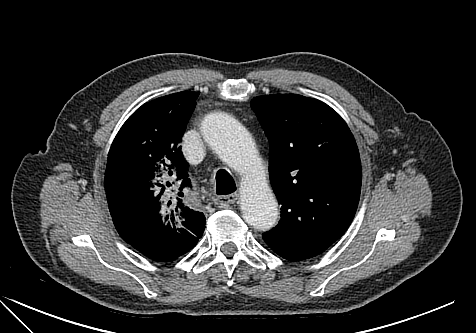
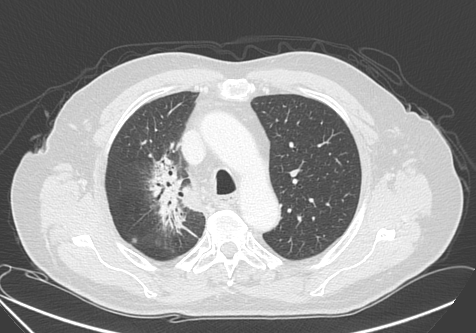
CT of the chest with intravenous contrast, axial slice at the level of the upper lung zones, mediastinal window, then lung window.
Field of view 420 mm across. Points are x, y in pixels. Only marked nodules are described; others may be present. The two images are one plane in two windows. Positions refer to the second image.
Description: Two nodules are seen on this slice. (1) 5 mm nodule in the right upper zone, posteriorly, at (134, 240). (2) 26 x 16 mm solid nodule in the right upper lobe, against the mediastinum or hilum, at (192, 200).
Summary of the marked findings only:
Two pulmonary nodules in the right lung, the largest 26 mm on this slice.